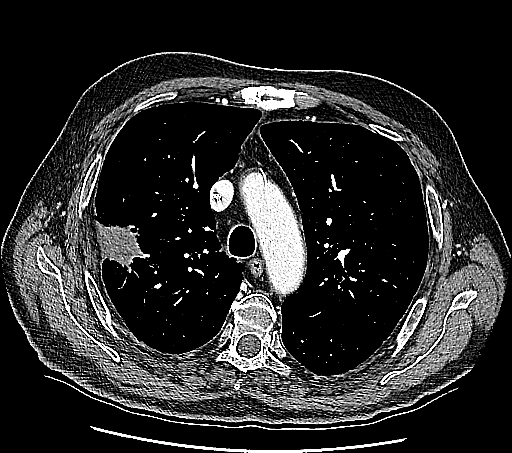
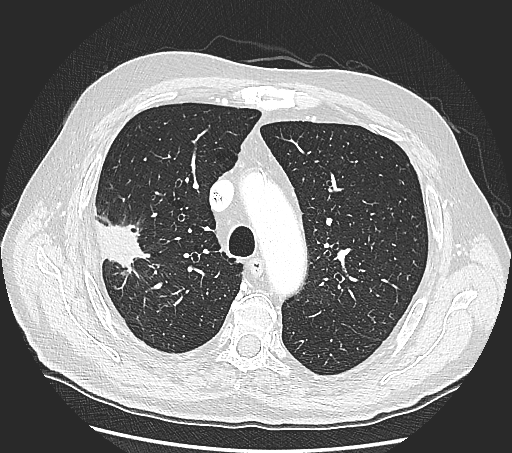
CT of the lungs, transverse slice, mediastinal window, then lung window.
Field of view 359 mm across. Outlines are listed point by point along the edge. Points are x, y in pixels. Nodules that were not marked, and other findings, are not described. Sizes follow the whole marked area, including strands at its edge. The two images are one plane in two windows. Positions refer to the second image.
Description: Irregularly shaped solid lung mass in the upper zone of the right lung, in contact with the chest wall pleura, about 4.5 x 3.2 cm. It is of uniform soft-tissue density and hides the vessels within it. On the soft-tissue window it remains visible, about 50 HU. Outline: (100, 217) (107, 224) (95, 220) (102, 259) (126, 268) (122, 274) (130, 273) (134, 259) (144, 258) (137, 235) (131, 231) (135, 225) (112, 225).
Impression: Solid lung mass in the upper zone of the right lung, 4.5 cm.